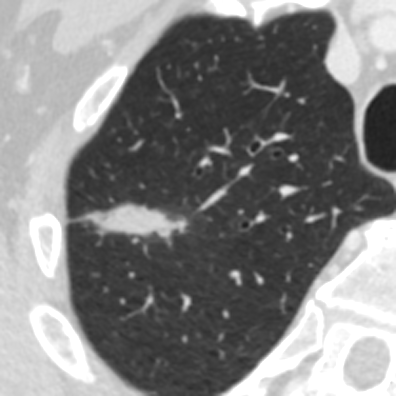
Chest CT, series of five enlarged axial images, cranial to caudal, lung window.
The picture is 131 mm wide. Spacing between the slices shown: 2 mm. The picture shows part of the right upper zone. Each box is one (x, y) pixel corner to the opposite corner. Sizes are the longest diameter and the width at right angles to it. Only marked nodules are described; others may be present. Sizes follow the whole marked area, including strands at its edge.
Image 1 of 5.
A band-like opacity is seen in the right upper zone, in contact with the chest wall pleura; it measures about 33 x 11 mm on this slice. It lies within (86, 204) to (184, 237).
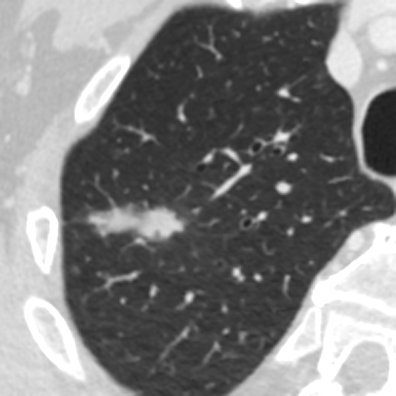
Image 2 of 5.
This slice shows a solid lesion of about 30 x 10 mm in the upper zone of the right lung. Its bounding box is (93, 209) to (182, 235).
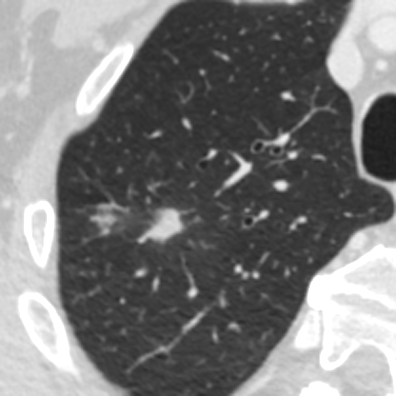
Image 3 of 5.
This slice shows a solid lesion of about 16 x 10 mm in the upper zone of the right lung. Position: (139, 209) to (182, 241).
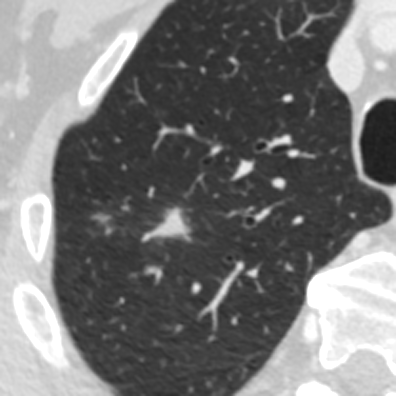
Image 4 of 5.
This slice shows a solid lesion of about 14 x 8 mm in the upper zone of the right lung. Location on the image: (148, 209) to (188, 237).
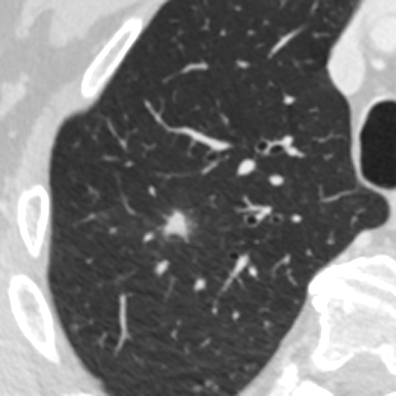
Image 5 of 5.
Solid lesion in the upper zone of the right lung, about 8 mm. Position: (167, 215) to (184, 237).
IMPRESSION: Solid lesion in the upper zone of the right lung, up to 33 mm on these images.